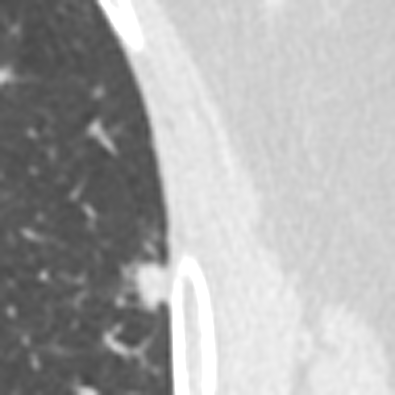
Thoracic CT, magnified axial slice, lung window (level -600, width 1600 HU).
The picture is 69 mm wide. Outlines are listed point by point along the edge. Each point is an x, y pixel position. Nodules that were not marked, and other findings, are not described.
Findings: This slice shows a solid nodule of about 0.7 x 0.5 cm in the lung, against the costal pleura. It is of uniform soft-tissue density and hides the vessels within it. Its edge follows 148,266 141,274 141,290 157,307 169,293 169,280 160,267.